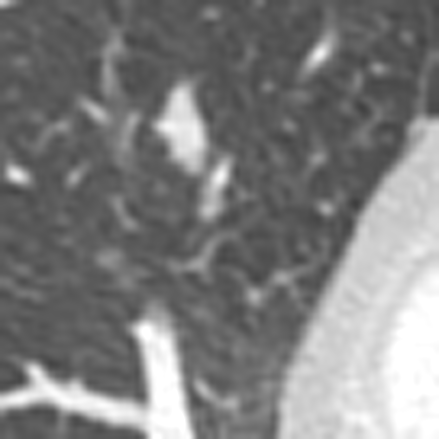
Chest CT, axial slice, magnified, lung window settings.
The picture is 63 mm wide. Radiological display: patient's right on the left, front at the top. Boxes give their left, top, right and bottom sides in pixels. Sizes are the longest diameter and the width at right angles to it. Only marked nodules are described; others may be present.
{"findings": "This slice shows an ovoid solid nodule of about 13 x 7 mm in the lung, away from the chest wall.", "appearance": "It is dense throughout, with no ground-glass part.", "position": "It lies within left=161, top=86, right=212, bottom=177.", "impression": "13 mm solid nodule in the lung."}